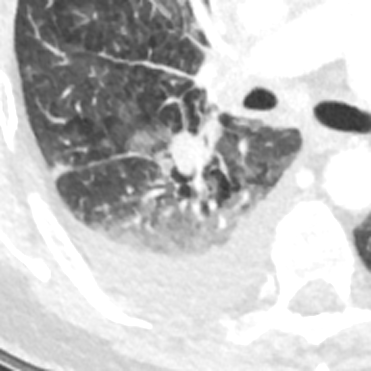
Chest CT, magnified axial slice, lung window (level -600, width 1500 HU).
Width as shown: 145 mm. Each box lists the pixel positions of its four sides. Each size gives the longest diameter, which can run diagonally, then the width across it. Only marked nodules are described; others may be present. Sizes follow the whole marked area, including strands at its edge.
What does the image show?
This slice shows a solid lesion of about 3.2 x 1.7 cm in the lung.
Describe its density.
It is dense throughout, with no ground-glass part.
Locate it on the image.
Its bounding box is left=169, top=112, right=218, bottom=191.